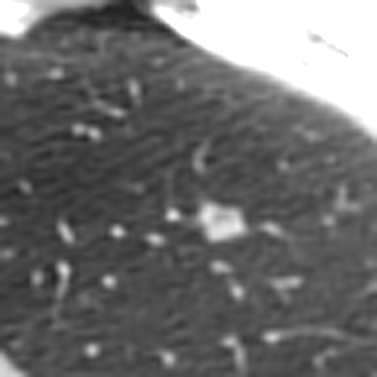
Thoracic CT, enlarged transverse slice, lung window.
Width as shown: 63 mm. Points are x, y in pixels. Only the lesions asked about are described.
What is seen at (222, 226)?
Solid nodule, about 0.8 x 0.7 cm.